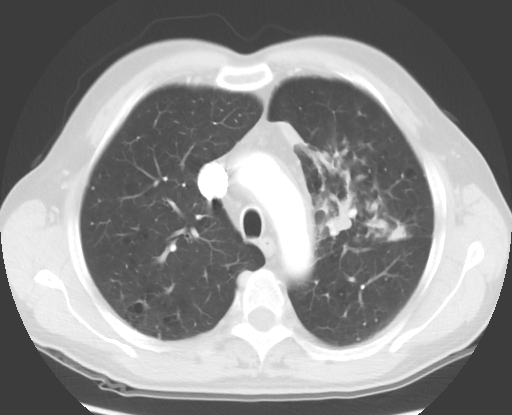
Chest CT, axial slice, lung window settings.
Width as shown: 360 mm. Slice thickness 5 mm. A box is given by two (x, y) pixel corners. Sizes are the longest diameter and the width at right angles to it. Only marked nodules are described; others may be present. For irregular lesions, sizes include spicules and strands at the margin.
FINDINGS: Solid nodule in the left upper lobe, about 17 x 13 mm. Its bounding box is (387, 220)-(407, 241).